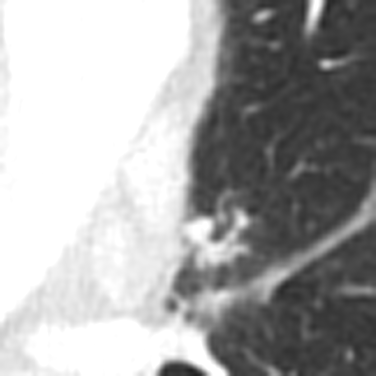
CT of the lungs, enlarged axial image, lung window.
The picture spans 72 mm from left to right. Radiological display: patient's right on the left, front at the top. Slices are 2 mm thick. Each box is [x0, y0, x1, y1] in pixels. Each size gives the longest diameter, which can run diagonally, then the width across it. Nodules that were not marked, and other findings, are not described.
Description: This slice shows an irregularly shaped solid lesion of about 12 by 9 mm in the lung, abutting the mediastinal or hilar structures. It lies within [192, 220, 252, 268].
Conclusion: Solid lesion in the lung, 12 mm.